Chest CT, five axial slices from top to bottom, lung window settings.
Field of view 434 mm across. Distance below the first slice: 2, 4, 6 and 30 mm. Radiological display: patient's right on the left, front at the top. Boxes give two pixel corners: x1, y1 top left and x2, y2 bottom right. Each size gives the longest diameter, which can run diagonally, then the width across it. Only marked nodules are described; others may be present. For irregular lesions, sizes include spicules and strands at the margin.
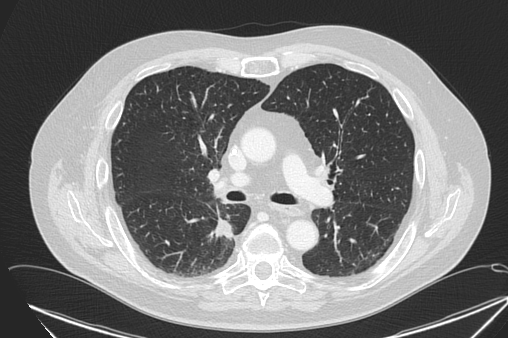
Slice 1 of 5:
A solid nodule is seen in the right mid zone, posteriorly; it measures about 21 by 16 mm on this slice. Position: x1=215 y1=218 x2=233 y2=239.
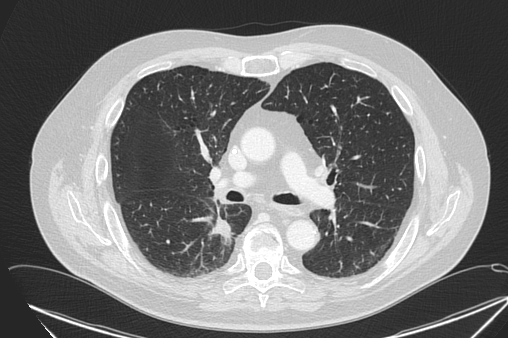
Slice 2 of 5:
At this level it is about 23 by 20 mm. It is of uniform soft-tissue density and hides the vessels within it. Its bounding box is x1=209 y1=215 x2=231 y2=239.
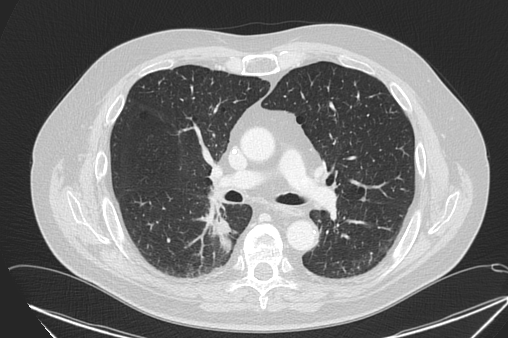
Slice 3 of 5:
The nodule measures about 30 by 15 mm here. Position: x1=214 y1=217 x2=232 y2=251.
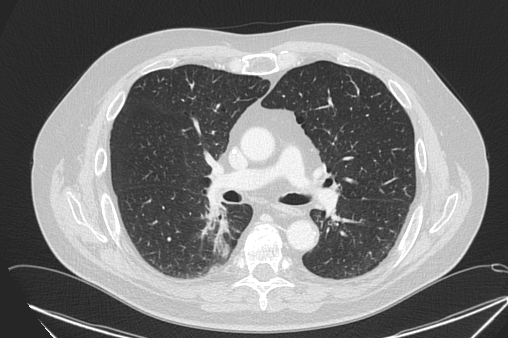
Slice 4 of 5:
The nodule measures about 34 by 16 mm here. Its bounding box is x1=213 y1=219 x2=229 y2=258.
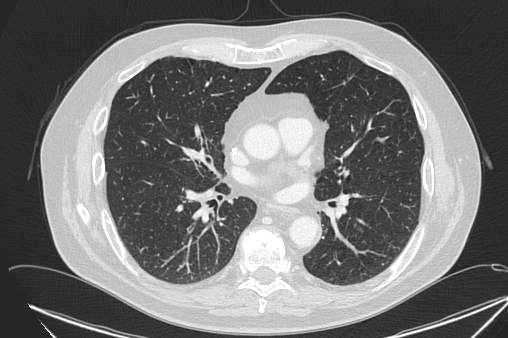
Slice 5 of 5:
No marked nodule on this slice.
Conclusion: Solid nodule in the right mid zone, up to 34 mm on these images.